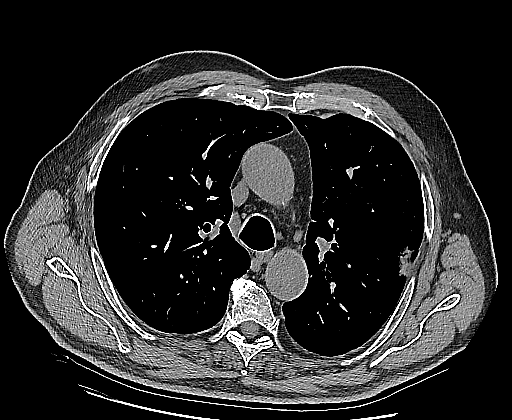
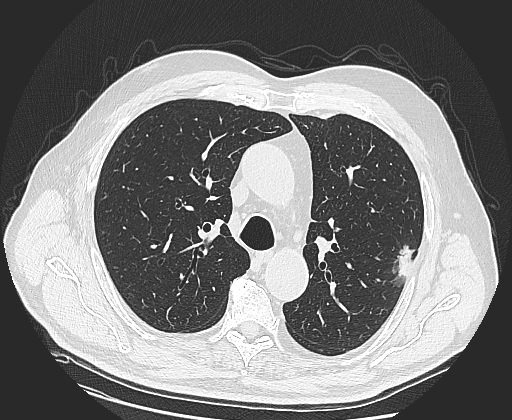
Thoracic CT without contrast, axial slice, shown in a soft-tissue window and a lung window.
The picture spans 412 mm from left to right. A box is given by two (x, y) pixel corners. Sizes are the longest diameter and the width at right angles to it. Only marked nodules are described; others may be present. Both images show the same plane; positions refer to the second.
Description: Nodule in the left lung, in contact with the chest wall pleura, about 2.7 x 1.7 cm. Location on the image: (393, 245)-(415, 276).
IMPRESSION: Left lung: nodule, 2.7 cm.